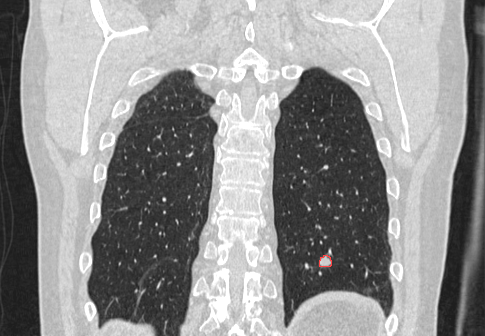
Thoracic CT, coronal reconstruction, lung window (level -450, width 1500 HU).
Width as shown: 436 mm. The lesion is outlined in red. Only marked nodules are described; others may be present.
FINDINGS: A solid nodule is seen in the left lower lobe; it measures about 1.1 x 1.0 cm on this plane. It is dense throughout, with no ground-glass part.